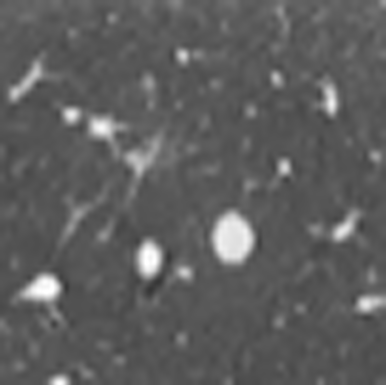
CT of the lungs, magnified sagittal reformat, lung window settings.
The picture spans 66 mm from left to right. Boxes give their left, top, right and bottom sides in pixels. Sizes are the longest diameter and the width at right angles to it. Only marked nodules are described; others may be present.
Description: There is a solid nodule in the lung, measuring about 9 x 6 mm. Location on the image: left=216, top=211, right=253, bottom=261.
Conclusion: Solid nodule in the lung, 9 mm.